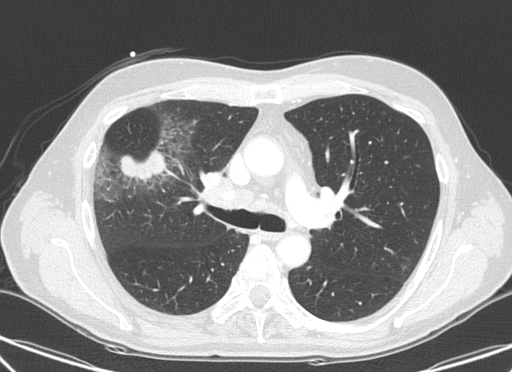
Thoracic CT, axial slice, lung window settings.
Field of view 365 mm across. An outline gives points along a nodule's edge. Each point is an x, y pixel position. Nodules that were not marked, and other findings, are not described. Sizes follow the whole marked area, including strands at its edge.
A solid mass is seen in the right upper lobe, anteriorly; it measures about 32 by 21 mm on this slice. Outline: (164, 157) (157, 150) (143, 162) (138, 162) (128, 156) (122, 158) (121, 167) (124, 174) (147, 178) (150, 177) (152, 173) (157, 174) (163, 171) (165, 168).